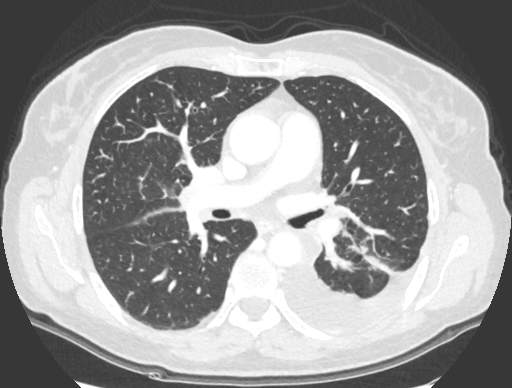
CT of the lungs with intravenous contrast, transverse slice, lung window (level -600, width 1500 HU).
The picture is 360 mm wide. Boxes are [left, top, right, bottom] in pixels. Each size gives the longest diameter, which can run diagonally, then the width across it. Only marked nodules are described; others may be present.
FINDINGS: A pulmonary nodule is seen in the left lung, posterior; it measures about 6 mm on this slice. It lies within [361, 247, 368, 253].